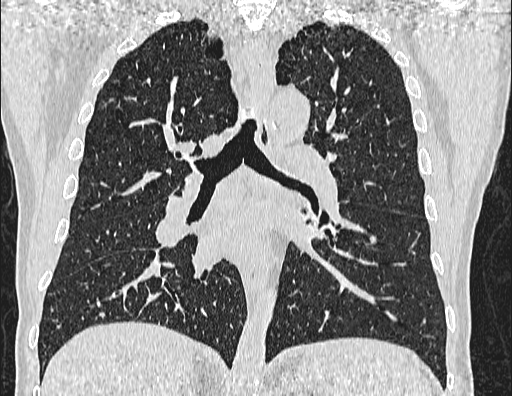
Chest CT without contrast, coronal reformat, lung window (level -450, width 1500 HU).
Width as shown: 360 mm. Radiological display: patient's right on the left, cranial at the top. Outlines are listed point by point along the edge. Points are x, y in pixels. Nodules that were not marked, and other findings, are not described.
FINDINGS: A solid mass is seen in the right mid zone; it measures about 24 x 22 mm on this plane. It is of uniform soft-tissue density and hides the vessels within it. Outline: 163,218 158,226 156,239 158,242 165,244 169,248 173,248 177,246 177,244 183,239 183,236 188,231 188,229 185,228 182,218.